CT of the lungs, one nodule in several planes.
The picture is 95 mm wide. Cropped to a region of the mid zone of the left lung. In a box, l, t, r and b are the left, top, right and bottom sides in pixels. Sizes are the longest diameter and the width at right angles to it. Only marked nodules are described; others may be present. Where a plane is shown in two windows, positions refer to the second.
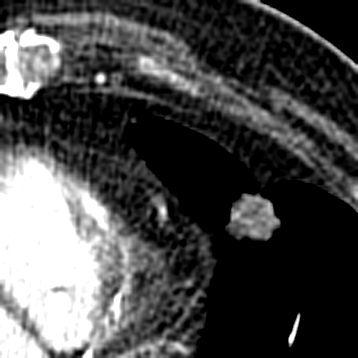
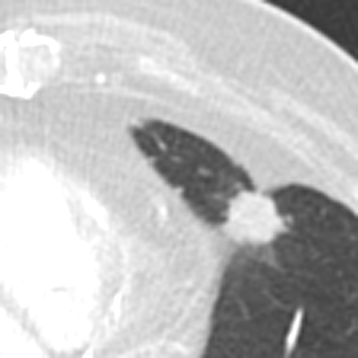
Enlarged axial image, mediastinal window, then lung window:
Solid nodule in the left mid lung, about 14 by 13 mm. On the soft-tissue window it remains visible, about 40 HU. It lies within l=227, t=193, r=280, b=239.
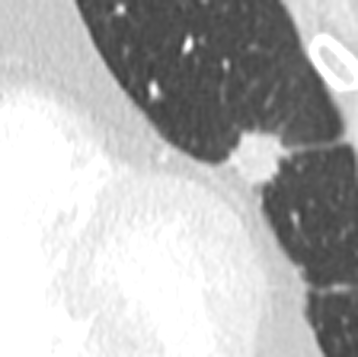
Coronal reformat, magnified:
It measures about 15 by 12 mm on this plane. Location on the image: l=230, t=135, r=280, b=183.
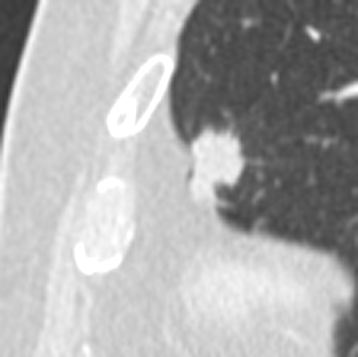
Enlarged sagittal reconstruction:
At this level it is about 18 by 14 mm. Location on the image: l=192, t=135, r=239, b=187.
Conclusion: Solid nodule in the mid zone of the left lung, up to 18 mm on these images.